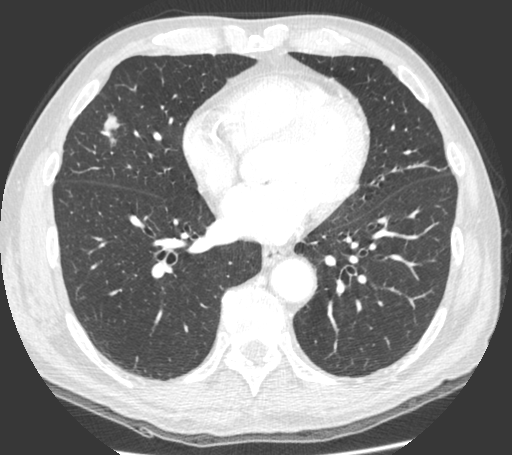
Chest CT with intravenous contrast, series of five axial images, cranial to caudal, lung window.
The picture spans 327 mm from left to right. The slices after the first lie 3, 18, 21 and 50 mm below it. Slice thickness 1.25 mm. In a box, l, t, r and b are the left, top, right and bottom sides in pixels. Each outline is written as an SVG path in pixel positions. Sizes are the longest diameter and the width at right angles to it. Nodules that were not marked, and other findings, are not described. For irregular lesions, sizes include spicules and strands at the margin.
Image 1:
Solid mass in the right lower zone, anteriorly, about 10 x 9 mm. It lies within l=105, t=116, r=119, b=131.
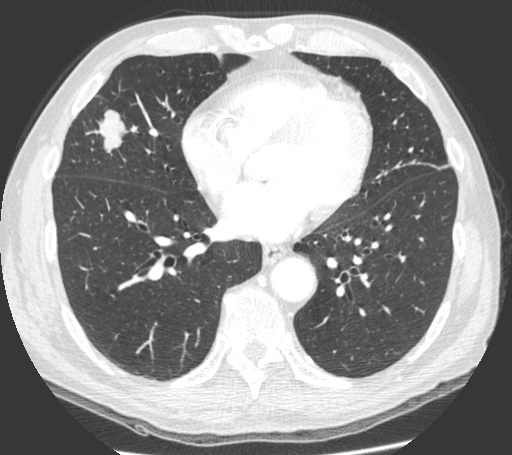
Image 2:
This slice shows a solid mass of about 25 x 16 mm in the right lower lung, anteriorly. Its bounding box is l=99, t=111, r=123, b=149.
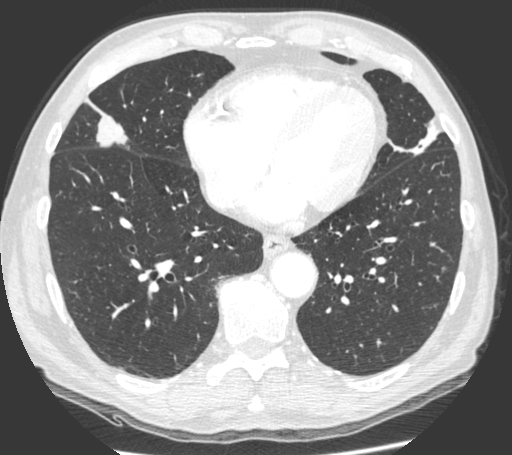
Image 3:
This slice shows a solid mass of about 37 x 17 mm in the right lower zone, anterior. Its edge follows M85 99L103 116L99 123L97 140L102 145H107L114 140L123 142L126 137L122 133L120 126Z.
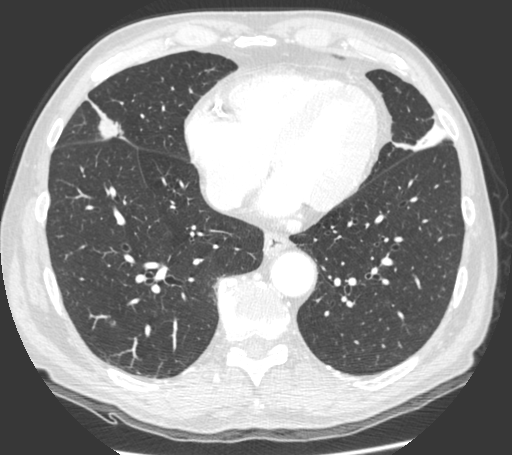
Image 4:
A solid mass is seen in the right lower zone, anteriorly; it measures about 25 x 12 mm on this slice. Its outline runs through M92 104L103 119L100 125L102 134L105 137L114 135L117 132V124L116 123L115 125H113L105 117L104 114Z.
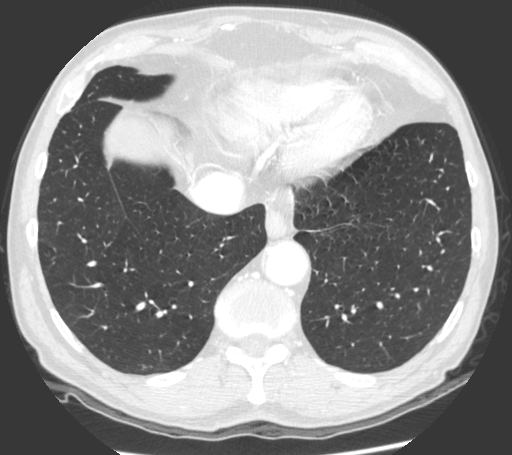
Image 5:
No marked nodule on this slice.
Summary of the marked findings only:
Solid mass in the right lower zone, up to 37 mm on these images.